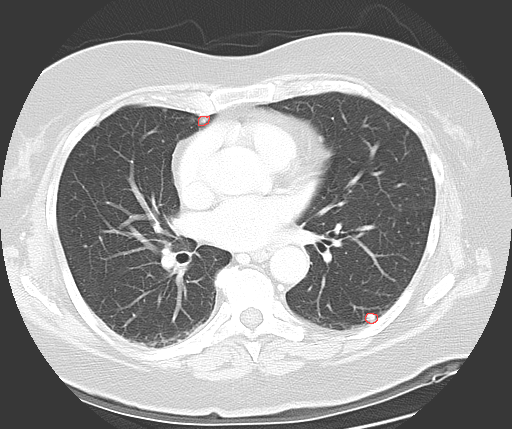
Thoracic CT, contrast-enhanced, axial image, lung window.
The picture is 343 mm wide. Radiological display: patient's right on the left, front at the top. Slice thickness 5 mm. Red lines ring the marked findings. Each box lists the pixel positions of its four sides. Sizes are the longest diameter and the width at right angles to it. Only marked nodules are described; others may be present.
There are two pulmonary nodules on this slice. (1) Lung nodule, 8 x 6 mm, in the mid zone of the right lung, anteriorly, against the mediastinum or hilum, within left=199, top=117, right=208, bottom=124. (2) Lung nodule, 7 mm, in the left lung, posterior, abutting the pleura, within left=366, top=314, right=376, bottom=322.